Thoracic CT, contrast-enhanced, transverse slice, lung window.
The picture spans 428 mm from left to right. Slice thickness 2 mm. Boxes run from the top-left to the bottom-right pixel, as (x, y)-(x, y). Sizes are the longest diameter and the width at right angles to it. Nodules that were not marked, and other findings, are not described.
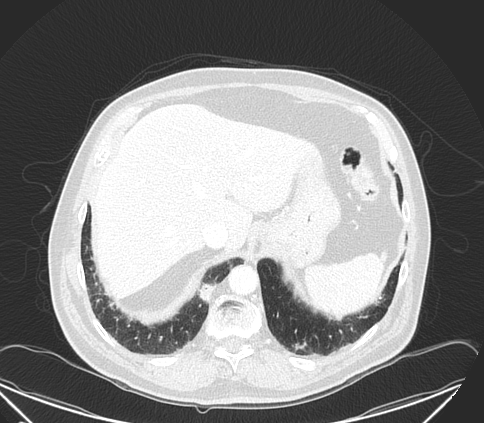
{"findings": "Solid pulmonary nodule in the right lower lobe, about 20 by 16 mm.", "position": "Its bounding box is (199, 284)-(217, 302).", "impression": "Solid pulmonary nodule in the right lower lobe, 20 mm."}